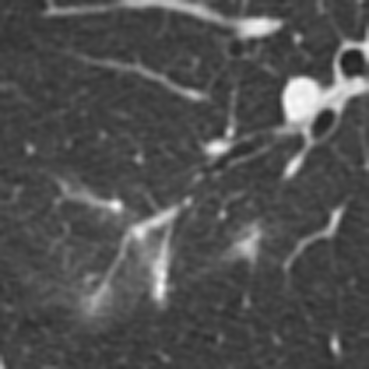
Thoracic CT, series of four enlarged axial images, cranial to caudal, lung window.
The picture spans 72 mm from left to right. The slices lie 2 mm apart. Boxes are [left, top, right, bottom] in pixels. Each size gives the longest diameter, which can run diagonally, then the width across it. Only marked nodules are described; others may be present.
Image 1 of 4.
This slice shows a solid nodule of about 10 x 6 mm in the lung, away from the chest wall. Location on the image: [232, 219, 263, 268].
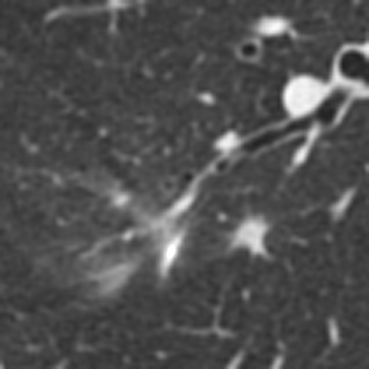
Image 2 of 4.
This slice shows a solid nodule of about 8 mm in the lung, away from the chest wall. Position: [233, 218, 269, 255].
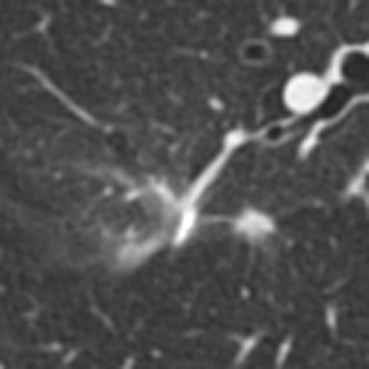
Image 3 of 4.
A solid nodule is seen in the lung, away from the chest wall; it measures about 8 mm on this slice. Its bounding box is [235, 211, 275, 245].
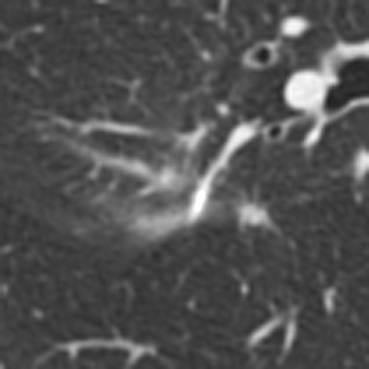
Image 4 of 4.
Solid nodule in the lung, about 5 mm. This slice passes near its lower edge. Position: [242, 207, 266, 224].
Summary: Solid nodule in the lung. It is 8 mm at its widest and spans 8 mm craniocaudally.